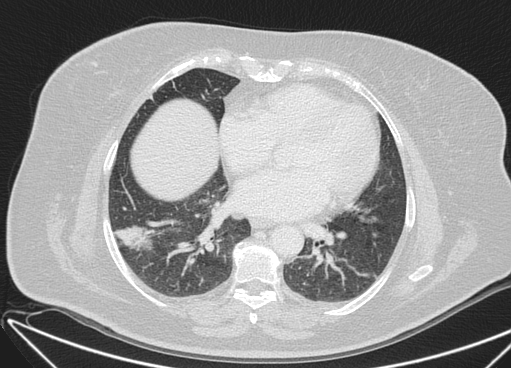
Chest CT with intravenous contrast, transverse slice, lung window (level -450, width 1500 HU).
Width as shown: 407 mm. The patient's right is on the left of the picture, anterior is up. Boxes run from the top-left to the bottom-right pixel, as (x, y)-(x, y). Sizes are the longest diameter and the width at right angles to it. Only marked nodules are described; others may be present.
FINDINGS: A mass is seen in the right lung, posterior; it measures about 3.5 x 2.1 cm on this slice. Its bounding box is (113, 225)-(153, 251).